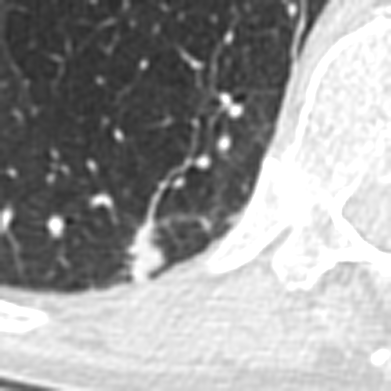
Chest CT, targeted axial image, lung window settings.
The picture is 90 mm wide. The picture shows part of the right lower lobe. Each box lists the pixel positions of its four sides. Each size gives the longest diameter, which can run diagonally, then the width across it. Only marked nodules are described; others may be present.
Description: This slice shows a solid pulmonary nodule of about 1.4 x 0.8 cm in the right lower lobe. Location on the image: left=130, top=221, right=165, bottom=278.